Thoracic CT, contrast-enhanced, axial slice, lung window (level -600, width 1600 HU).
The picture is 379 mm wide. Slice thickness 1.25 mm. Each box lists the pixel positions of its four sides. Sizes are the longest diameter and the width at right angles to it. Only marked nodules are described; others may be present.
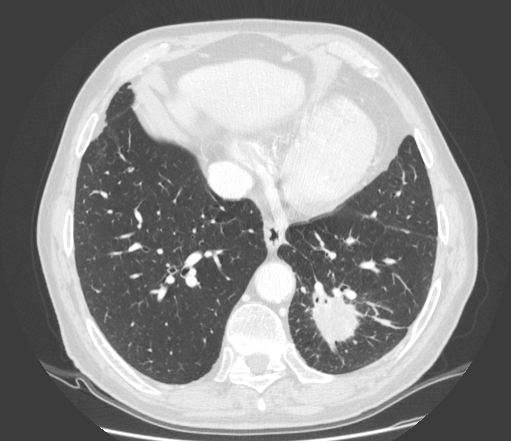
- Findings: There is a mass in the left lung, posteriorly, measuring about 47 by 35 mm.
- Position: left=312, top=293, right=361, bottom=353.